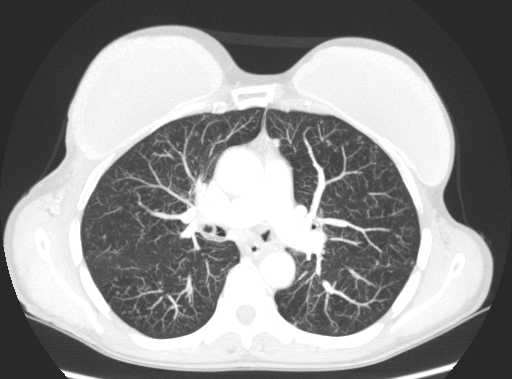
CT of the lungs, axial MIP over 10 mm, lung window settings.
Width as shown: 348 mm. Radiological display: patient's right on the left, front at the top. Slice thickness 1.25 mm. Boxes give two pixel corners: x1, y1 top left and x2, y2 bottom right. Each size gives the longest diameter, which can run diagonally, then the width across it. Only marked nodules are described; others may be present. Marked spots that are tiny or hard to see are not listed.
FINDINGS: There is a solid pulmonary nodule in the left lung, anteriorly, measuring about 0.8 x 0.7 cm. It lies within x1=272 y1=138 x2=280 y2=149.
Summary: Left lung: solid pulmonary nodule, 0.8 cm.